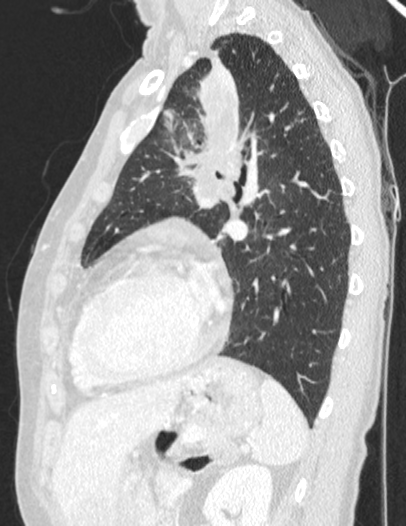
Chest CT with intravenous contrast, sagittal reformatted image, lung window (level -500, width 1500 HU).
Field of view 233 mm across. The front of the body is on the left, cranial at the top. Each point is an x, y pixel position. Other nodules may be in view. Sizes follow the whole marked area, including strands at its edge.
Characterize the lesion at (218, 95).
Irregular solid mass in the upper lobe, about 7.8 x 3.3 cm.